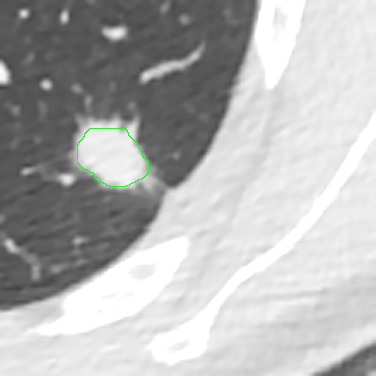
Thoracic CT, enlarged axial slice, lung window settings.
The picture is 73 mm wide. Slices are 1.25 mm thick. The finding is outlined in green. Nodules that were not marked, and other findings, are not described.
- Findings: A solid nodule is seen in the lung, peripheral; it measures about 14 by 11 mm on this slice.